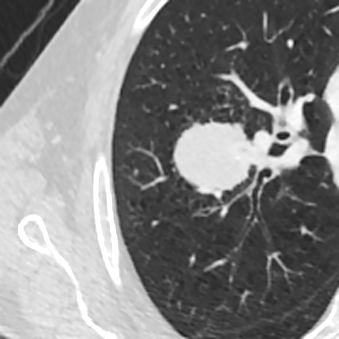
Thoracic CT, targeted axial slice, lung window settings.
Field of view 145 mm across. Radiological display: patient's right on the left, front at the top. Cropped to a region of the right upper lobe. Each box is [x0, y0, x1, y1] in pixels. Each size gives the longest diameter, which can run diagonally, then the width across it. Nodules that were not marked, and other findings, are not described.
There is a solid mass in the right upper lobe, measuring about 4.0 x 3.2 cm. It lies within [175, 124, 268, 197].